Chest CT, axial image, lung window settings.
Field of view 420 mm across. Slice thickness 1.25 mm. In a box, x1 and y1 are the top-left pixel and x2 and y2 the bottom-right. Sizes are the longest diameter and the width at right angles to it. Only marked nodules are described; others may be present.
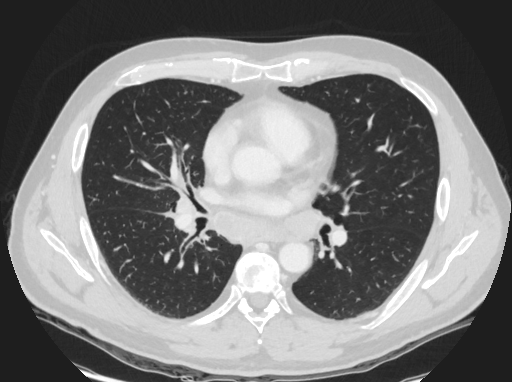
On this image: A solid mass is seen in the mid zone of the right lung; it measures about 1.7 x 1.5 cm on this slice. Its bounding box is x1=177 y1=197 x2=193 y2=215.